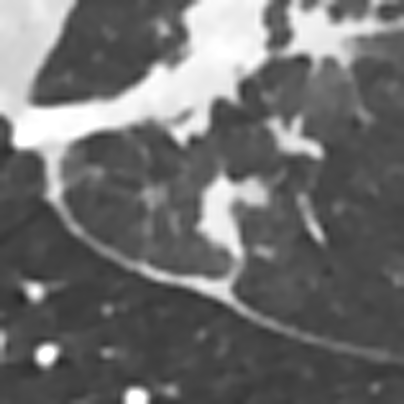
Chest CT, targeted transverse slice, lung window.
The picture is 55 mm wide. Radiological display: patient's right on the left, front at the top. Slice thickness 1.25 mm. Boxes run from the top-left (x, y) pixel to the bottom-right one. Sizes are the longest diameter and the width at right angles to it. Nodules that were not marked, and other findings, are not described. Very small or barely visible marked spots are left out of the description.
On this image: This slice shows a lobulated or irregular solid nodule of about 10 x 9 mm in the lung, surrounded by aerated lung. It is of uniform soft-tissue density and hides the vessels within it. Position: (205, 179) to (265, 254).